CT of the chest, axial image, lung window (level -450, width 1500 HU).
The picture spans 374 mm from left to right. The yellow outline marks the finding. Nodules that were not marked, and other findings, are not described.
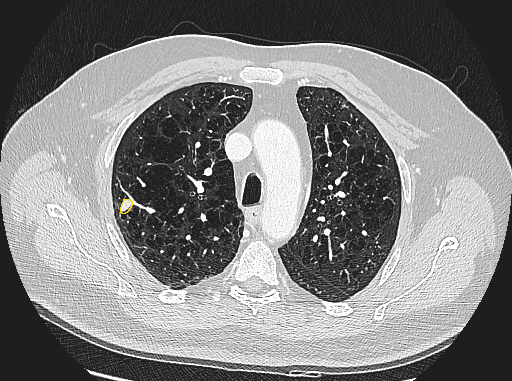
On this image: Solid pulmonary nodule in the right upper lobe, subpleural, about 1.0 x 0.6 cm. It is of uniform soft-tissue density and hides the vessels within it. It lies about 5 mm from the chest wall pleura.
Conclusion: Right upper lobe: solid pulmonary nodule, 1.0 cm.